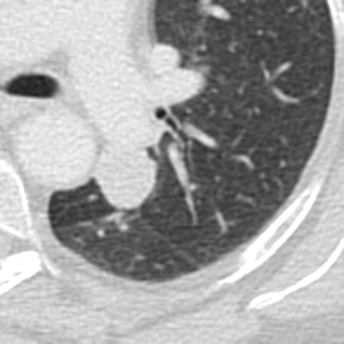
Chest CT, axial image, magnified, lung window settings.
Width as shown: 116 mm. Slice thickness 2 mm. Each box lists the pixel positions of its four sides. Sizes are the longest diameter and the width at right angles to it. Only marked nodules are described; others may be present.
- Findings: A solid nodule is seen in the lung; it measures about 2.5 x 2.3 cm on this slice.
- Position: left=92, top=144, right=159, bottom=211.
- Impression: 2.5 cm solid nodule in the lung.